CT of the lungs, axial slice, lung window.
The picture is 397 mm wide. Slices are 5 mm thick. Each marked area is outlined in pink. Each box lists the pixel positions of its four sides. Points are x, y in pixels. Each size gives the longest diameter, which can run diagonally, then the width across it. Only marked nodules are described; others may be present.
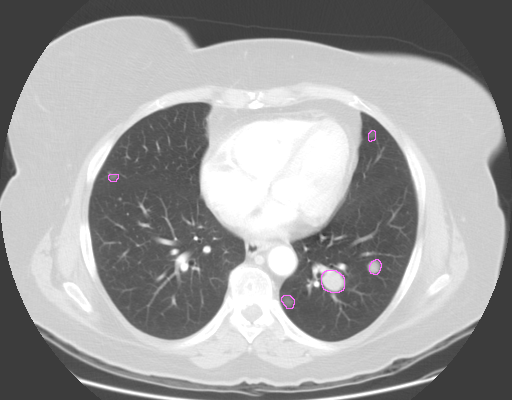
FINDINGS: This slice shows five pulmonary nodules. (1) Solid nodule, 7 by 5 mm, in the right lung, within left=109, top=175, right=117, bottom=180. (2) Nodule, 10 by 8 mm, in the left lower zone, posterior, within left=282, top=296, right=293, bottom=307. (3) Solid nodule, 19 by 16 mm, in the left lung, posterior, away from the chest wall, within left=322, top=271, right=343, bottom=291. (4) 7 by 5 mm nodule in the left lung, anterior, close to the pleura, at (372, 135). (5) Nodule, 11 by 8 mm, in the left lung, away from the chest wall, within left=370, top=260, right=380, bottom=273.
Summary: Multiple pulmonary nodules in both lungs, up to 19 mm here.